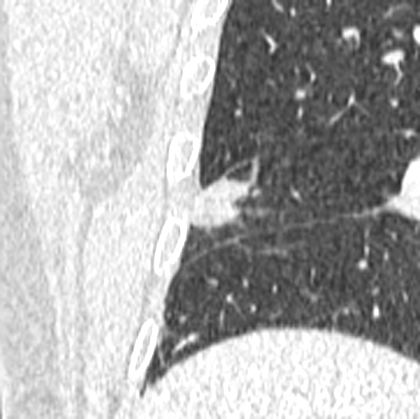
CT of the lungs, enlarged coronal reconstruction, lung window settings.
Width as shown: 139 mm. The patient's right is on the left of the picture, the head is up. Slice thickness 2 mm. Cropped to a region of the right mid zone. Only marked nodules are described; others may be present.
Description: There is a solid nodule in the right mid zone, measuring about 24 by 15 mm. It is dense throughout, with no ground-glass part.